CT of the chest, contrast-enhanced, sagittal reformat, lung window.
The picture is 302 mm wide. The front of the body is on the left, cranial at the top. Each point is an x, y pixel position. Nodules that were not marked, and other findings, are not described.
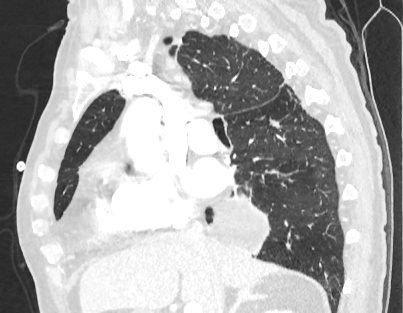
There is a solid nodule in the lung, posteriorly, measuring about 7 x 5 mm. It is of uniform soft-tissue density and hides the vessels within it. It lies at (275, 124).